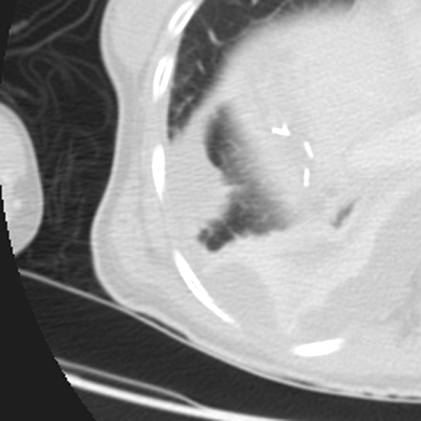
Thoracic CT, axial image, magnified, lung window.
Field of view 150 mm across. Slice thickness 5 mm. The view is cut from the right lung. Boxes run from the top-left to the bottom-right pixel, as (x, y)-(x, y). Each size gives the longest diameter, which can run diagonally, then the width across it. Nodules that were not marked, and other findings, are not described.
This slice shows a solid lesion of about 4.2 x 2.4 cm in the right lung. It is of uniform soft-tissue density and hides the vessels within it. Its bounding box is (172, 122)-(233, 239).